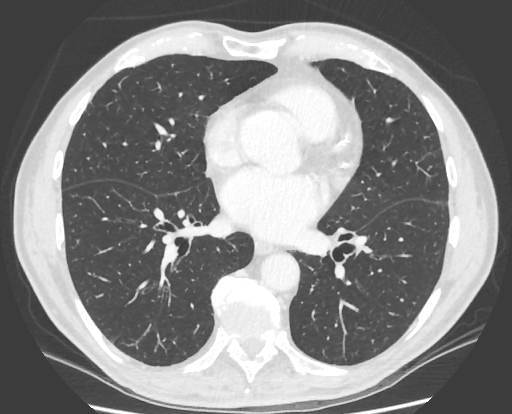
Thoracic CT, contrast-enhanced, seven axial slices from top to bottom, lung window.
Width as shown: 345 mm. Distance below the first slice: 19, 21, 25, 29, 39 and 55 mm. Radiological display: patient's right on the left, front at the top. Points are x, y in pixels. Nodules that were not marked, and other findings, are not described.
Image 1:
No nodule is marked on this slice.
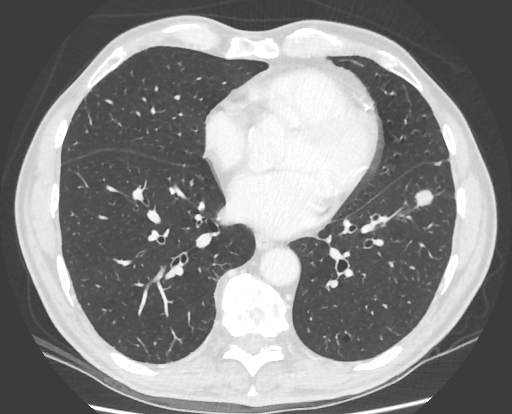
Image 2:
There is a solid nodule in the left lower zone, measuring about 16 x 13 mm. It is of uniform soft-tissue density and hides the vessels within it. Location on the image: (424, 198).
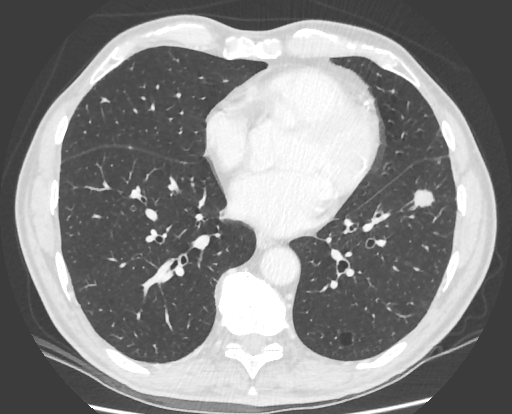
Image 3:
Solid nodule in the left lower zone, about 20 x 15 mm. Location on the image: (423, 198).
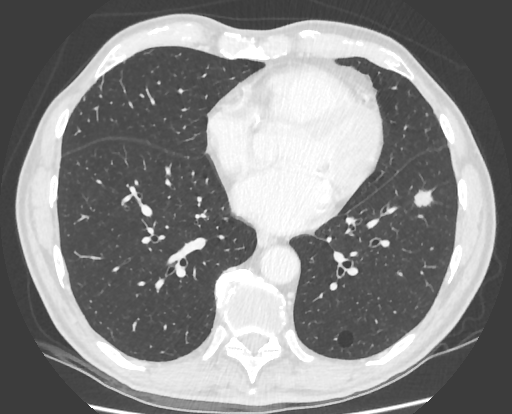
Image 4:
This slice shows a solid nodule of about 15 x 13 mm in the left lower lung. Position: (423, 199).
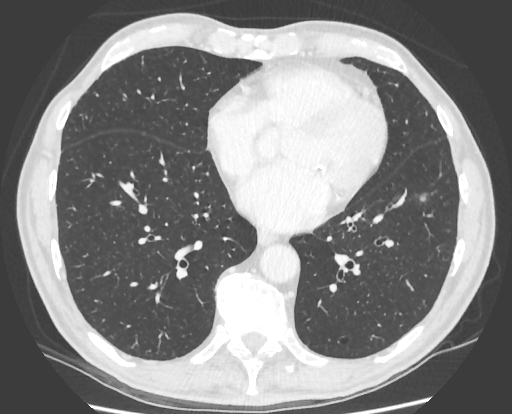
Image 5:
Solid nodule in the left lower zone, about 8 x 5 mm. It is larger on the slices above. Position: (423, 198).
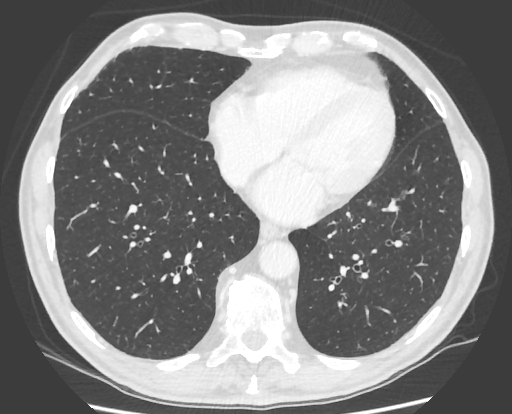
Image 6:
No marked nodule on this slice.
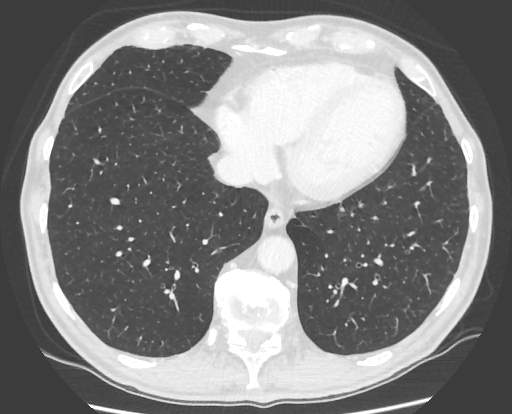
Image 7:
No nodule is recorded at this level.
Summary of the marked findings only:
Solid nodule in the left lower zone. It has a volume of about 1.7 mL and a craniocaudal extent of 14 mm.